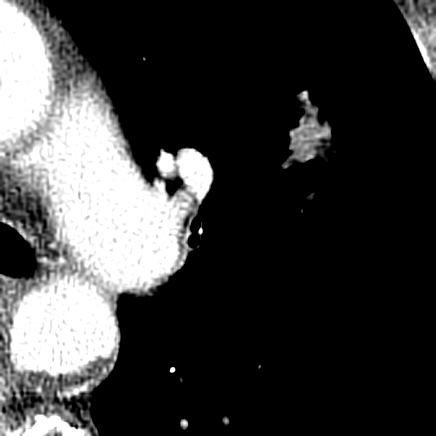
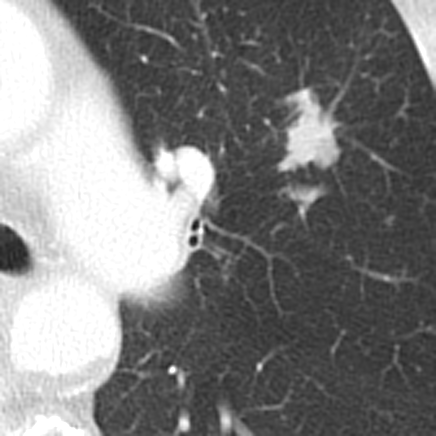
CT of the chest, targeted axial image, shown in a soft-tissue window and a lung window.
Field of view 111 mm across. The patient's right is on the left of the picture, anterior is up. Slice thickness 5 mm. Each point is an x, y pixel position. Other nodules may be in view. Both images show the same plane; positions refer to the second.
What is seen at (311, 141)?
Solid nodule in the lung, away from the chest wall, about 2.3 x 1.6 cm. It is dense throughout, with no ground-glass part.